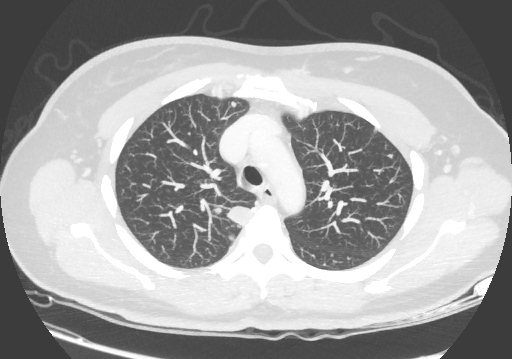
Thoracic CT, axial maximum intensity projection, 9 mm slab, lung window (level -600, width 1600 HU).
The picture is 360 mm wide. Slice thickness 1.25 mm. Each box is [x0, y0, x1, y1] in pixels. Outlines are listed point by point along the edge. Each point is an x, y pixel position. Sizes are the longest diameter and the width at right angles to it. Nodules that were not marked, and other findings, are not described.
{"findings": "Five nodules are seen on this projection. (1) 6 mm nodule in the right lung, within [214, 208, 222, 214]. (2) 5 mm solid nodule in the right lung, posteriorly, at (231, 238). (3) 5 mm nodule in the right lung, anterior, at (233, 104). (4) 22 x 16 mm solid nodule in the right lung, outline 226,217 235,223 243,226 252,217 256,207 247,208 242,206 234,206 228,211. (5) 5 mm nodule in the left lung, anteriorly, within [387, 154, 393, 160].", "impression": "Multiple pulmonary nodules in both lungs, up to 22 mm here."}